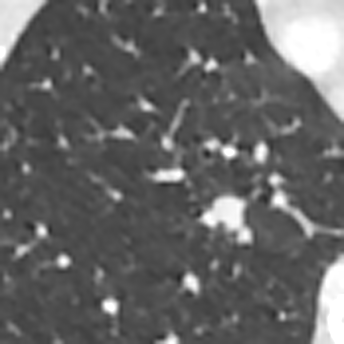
Chest CT, enlarged axial image, lung window.
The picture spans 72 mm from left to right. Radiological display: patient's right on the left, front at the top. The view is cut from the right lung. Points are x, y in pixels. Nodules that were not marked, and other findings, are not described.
There is a solid nodule in the right lung, surrounded by aerated lung, measuring about 6 mm. Location on the image: (230, 211).